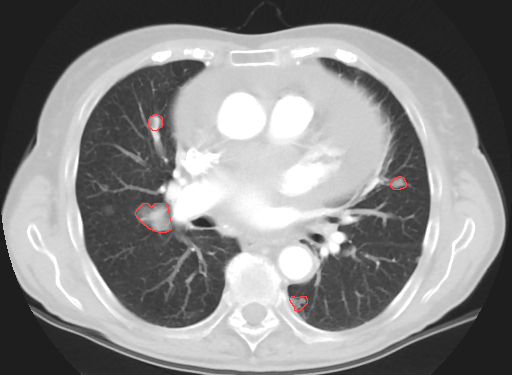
Thoracic CT, axial image, lung window.
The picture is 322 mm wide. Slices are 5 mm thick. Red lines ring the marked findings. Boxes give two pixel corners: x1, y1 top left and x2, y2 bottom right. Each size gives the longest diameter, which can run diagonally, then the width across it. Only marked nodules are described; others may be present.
{"findings": "This slice shows four pulmonary nodules. (1) Lung nodule, 0.9 x 0.8 cm, in the mid zone of the right lung, anterior, within x1=149 y1=115 x2=161 y2=129. (2) 2.4 x 1.8 cm solid lung nodule in the right mid zone, abutting the mediastinal or hilar structures, within x1=136 y1=204 x2=170 y2=231. (3) Lung nodule, 1.1 x 0.9 cm, in the mid zone of the left lung, posteriorly, abutting the mediastinal or hilar structures, within x1=290 y1=297 x2=306 y2=309. (4) Lung nodule, 0.9 x 0.7 cm, in the mid zone of the left lung, within x1=391 y1=177 x2=405 y2=188.", "impression": "Four pulmonary nodules in both lungs, the largest 2.4 cm on this slice."}